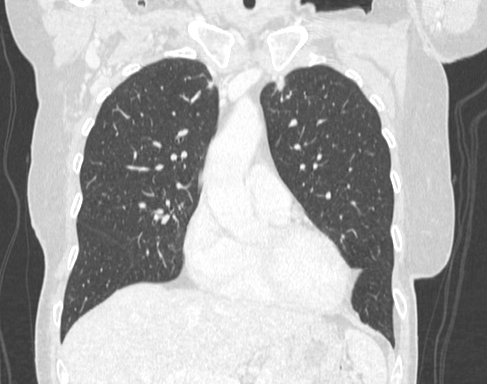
Thoracic CT, coronal reformatted image, lung window.
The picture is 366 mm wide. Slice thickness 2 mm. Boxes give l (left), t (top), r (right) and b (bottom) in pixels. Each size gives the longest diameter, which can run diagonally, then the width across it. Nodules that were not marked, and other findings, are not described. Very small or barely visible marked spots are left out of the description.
- Findings: A lesion is seen in the left upper lobe; it measures about 0.8 x 0.6 cm on this plane.
- Position: l=276, t=82, r=284, b=92.